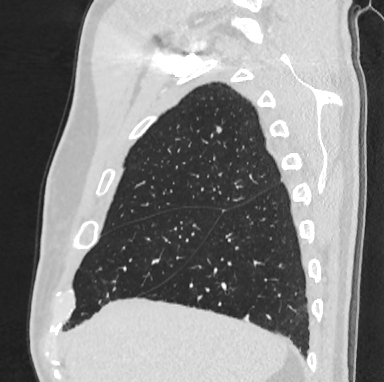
Chest CT, contrast-enhanced, sagittal reformat, lung window.
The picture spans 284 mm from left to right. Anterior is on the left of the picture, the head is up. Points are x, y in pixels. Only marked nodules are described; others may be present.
A nodule is seen in the upper lobe; it measures about 5 mm on this plane. Position: (219, 129).